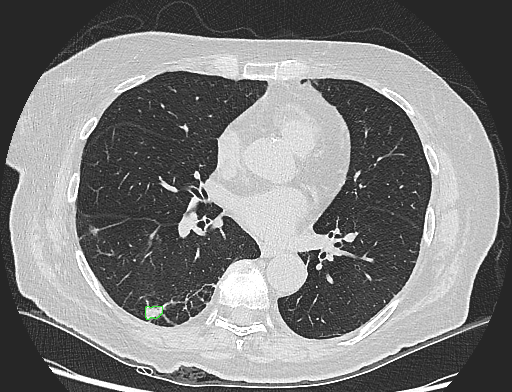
Thoracic CT, axial image, lung window (level -500, width 1500 HU).
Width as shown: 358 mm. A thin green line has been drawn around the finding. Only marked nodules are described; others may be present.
FINDINGS: Solid nodule in the right lung, posteriorly, about 13 by 10 mm. It is of uniform soft-tissue density and hides the vessels within it.